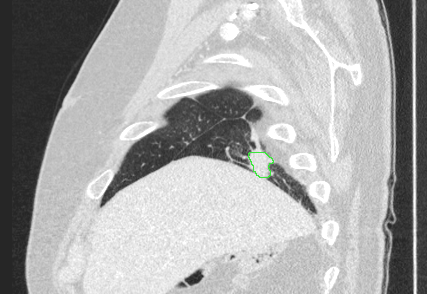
CT of the lungs with intravenous contrast, sagittal reconstruction, lung window settings.
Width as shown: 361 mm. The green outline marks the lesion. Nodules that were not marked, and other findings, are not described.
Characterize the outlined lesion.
This plane shows a solid nodule of about 25 x 18 mm in the lower lobe.
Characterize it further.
It is of uniform soft-tissue density and hides the vessels within it.